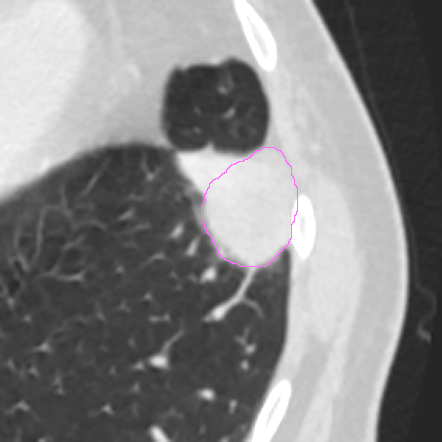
Thoracic CT, magnified transverse slice, lung window (level -500, width 1500 HU).
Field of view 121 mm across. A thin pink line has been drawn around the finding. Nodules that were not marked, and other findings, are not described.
This slice shows a solid mass of about 33 x 25 mm in the lung.